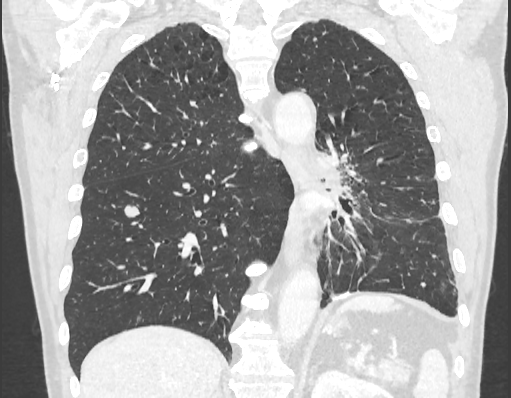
CT of the lungs, coronal reformatted image, lung window.
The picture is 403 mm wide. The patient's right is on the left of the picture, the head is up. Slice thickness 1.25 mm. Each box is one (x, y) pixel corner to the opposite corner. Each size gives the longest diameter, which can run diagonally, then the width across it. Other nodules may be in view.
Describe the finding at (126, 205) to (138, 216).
Solid lung nodule in the right mid zone, about 1.2 x 1.1 cm. It is of uniform soft-tissue density and hides the vessels within it.